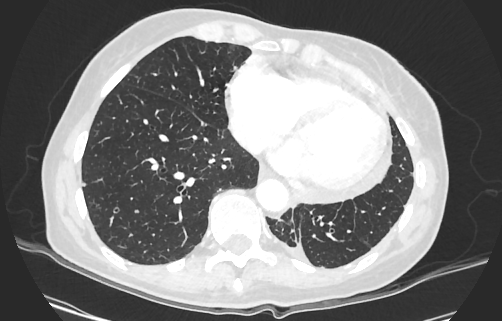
CT of the lungs, axial image, lung window (level -550, width 1400 HU).
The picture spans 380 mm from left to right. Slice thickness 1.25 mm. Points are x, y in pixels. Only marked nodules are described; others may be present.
Two nodules are seen on this slice. (1) Nodule, 0.4 x 0.3 cm, in the lower zone of the right lung, against the costal pleura, at (84, 184). (2) 0.4 x 0.3 cm nodule in the lower zone of the right lung, posterior, at (136, 211).